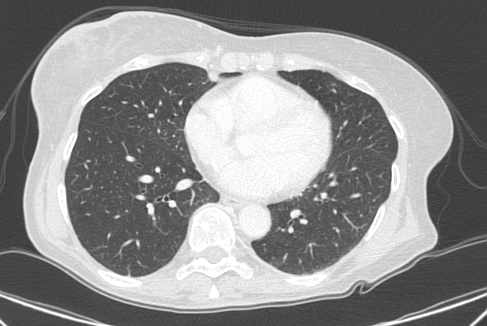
CT of the chest with intravenous contrast, axial image, lung window (level -600, width 1600 HU).
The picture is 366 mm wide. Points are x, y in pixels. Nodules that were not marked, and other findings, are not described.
Description: This slice shows a solid nodule of about 8 mm in the right lung, anteriorly. Position: (213, 76).